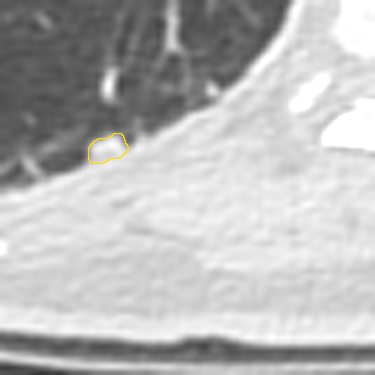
CT of the lungs, magnified transverse slice, lung window (level -600, width 1600 HU).
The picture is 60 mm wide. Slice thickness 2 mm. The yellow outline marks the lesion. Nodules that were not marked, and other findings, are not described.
Description: This slice shows a solid nodule of about 6 by 4 mm in the lung.